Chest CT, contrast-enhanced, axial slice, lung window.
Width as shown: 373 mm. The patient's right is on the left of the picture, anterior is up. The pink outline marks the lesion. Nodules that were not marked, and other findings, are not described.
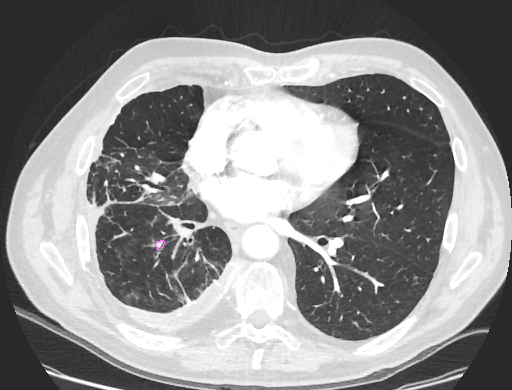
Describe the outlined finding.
Solid nodule in the right lung, away from the chest wall, about 6 x 4 mm.